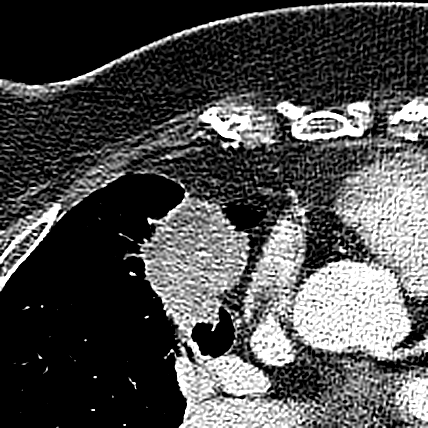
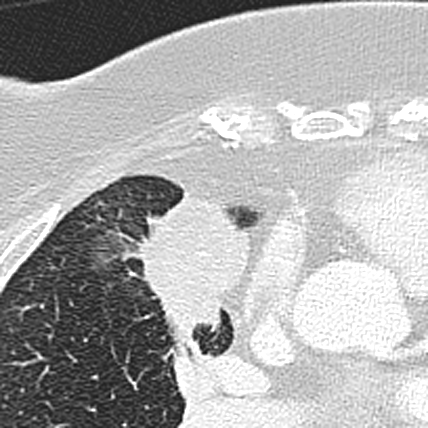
Chest CT, axial image, magnified, shown in a soft-tissue window and a lung window.
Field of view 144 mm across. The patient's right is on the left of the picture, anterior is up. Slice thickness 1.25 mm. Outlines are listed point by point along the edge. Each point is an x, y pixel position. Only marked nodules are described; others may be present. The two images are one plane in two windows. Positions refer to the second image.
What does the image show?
There is a solid mass in the lung, against the mediastinum or hilum, measuring about 50 x 36 mm.
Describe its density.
It is of soft-tissue attenuation, about 80 HU.
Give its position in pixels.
Outline: 197,197 182,198 162,216 143,246 147,286 165,312 172,336 185,347 192,342 196,331 221,320 226,298 244,272 251,250 249,234 229,212.